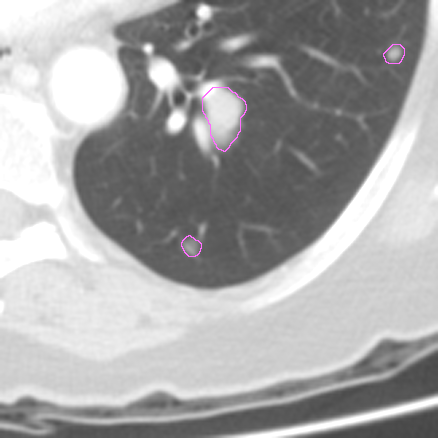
CT of the lungs, targeted axial slice, lung window.
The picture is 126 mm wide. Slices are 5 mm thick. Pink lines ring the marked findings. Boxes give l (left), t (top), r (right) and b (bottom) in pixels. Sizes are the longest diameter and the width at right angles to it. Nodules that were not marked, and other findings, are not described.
There are three pulmonary nodules on this slice. (1) Nodule, 5 mm, close to the pleura, within l=183, t=237, r=199, b=254. (2) 18 by 12 mm solid nodule, within l=204, t=89, r=244, b=149. (3) Nodule, 5 mm, subpleural, within l=385, t=46, r=402, b=61.